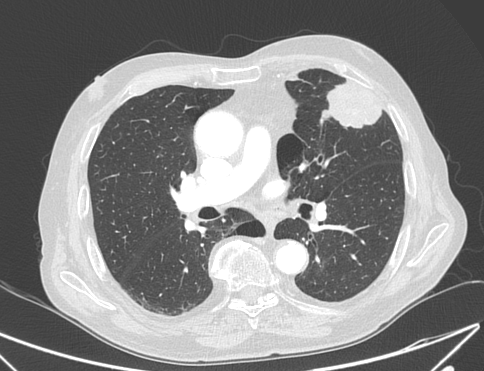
CT of the chest, series of five axial images, cranial to caudal, lung window (level -600, width 1600 HU).
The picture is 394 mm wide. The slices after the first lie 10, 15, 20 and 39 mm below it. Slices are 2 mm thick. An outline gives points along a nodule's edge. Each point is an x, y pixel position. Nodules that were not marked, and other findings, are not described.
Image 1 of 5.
This slice shows a solid mass of about 4.8 x 4.0 cm in the mid zone of the left lung, anterior, in contact with the chest wall pleura. Its edge follows (328, 94) (330, 109) (324, 112) (324, 117) (331, 113) (344, 125) (351, 124) (361, 127) (363, 124) (371, 123) (377, 119) (381, 109) (381, 104) (366, 87) (349, 80).
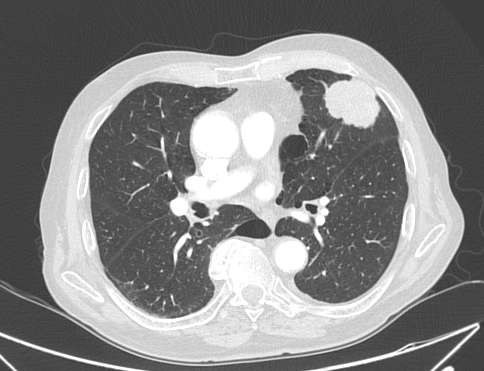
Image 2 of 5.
A solid mass is seen in the left mid lung, anterior, abutting the pleura; it measures about 4.6 x 3.8 cm on this slice. Outline: (329, 88) (326, 104) (331, 114) (342, 117) (346, 123) (354, 123) (357, 126) (367, 126) (374, 122) (377, 105) (373, 92) (367, 84) (353, 79) (351, 82) (341, 82).
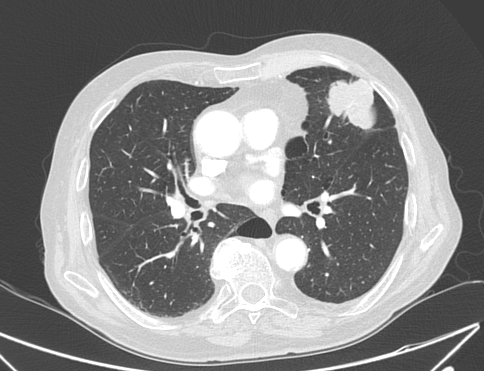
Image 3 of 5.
Solid mass in the left mid lung, anterior, in contact with the chest wall pleura, about 4.5 x 3.7 cm. It is of uniform soft-tissue density and hides the vessels within it. Its outline runs through (337, 83) (338, 86) (333, 87) (330, 105) (333, 111) (339, 115) (345, 110) (357, 125) (363, 128) (371, 126) (369, 108) (373, 98) (369, 84) (362, 78) (351, 85).
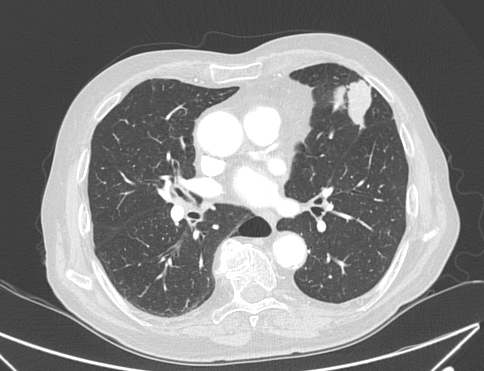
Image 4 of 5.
This slice shows a solid mass of about 3.9 x 1.9 cm in the left mid zone, anteriorly. Outline: (362, 81) (348, 87) (350, 89) (348, 94) (348, 100) (349, 101) (349, 115) (356, 124) (363, 128) (364, 127) (364, 114) (367, 107) (371, 102) (371, 96) (370, 95) (370, 86).
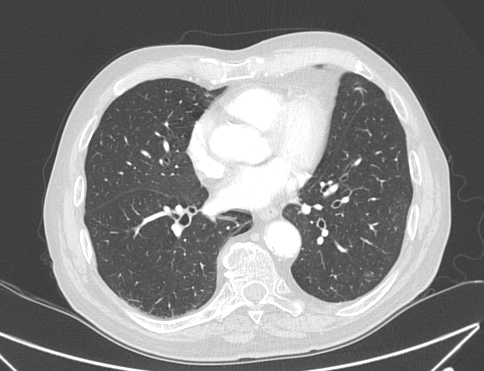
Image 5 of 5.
No nodule is recorded at this level.
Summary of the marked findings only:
Solid mass in the left mid lung, up to 4.8 cm on these images.